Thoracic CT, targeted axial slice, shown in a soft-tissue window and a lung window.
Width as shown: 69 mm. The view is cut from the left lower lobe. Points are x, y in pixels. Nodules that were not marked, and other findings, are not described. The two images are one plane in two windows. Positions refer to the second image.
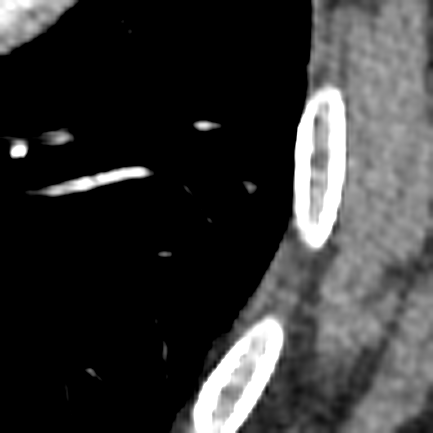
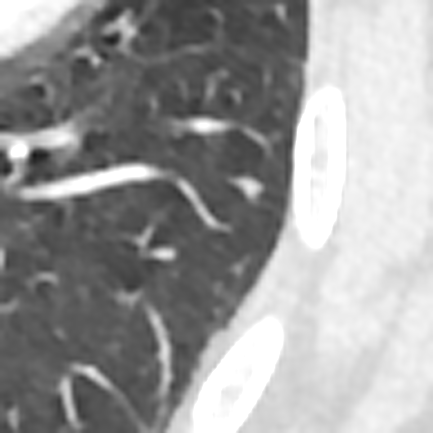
Findings: A pulmonary nodule is seen in the left lower lobe, close to the pleura; it measures about 5 mm on this slice. It lies about 4 mm from the chest wall pleura. Location on the image: (251, 189).
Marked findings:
Pulmonary nodule in the left lower lobe, mean diameter 5 mm.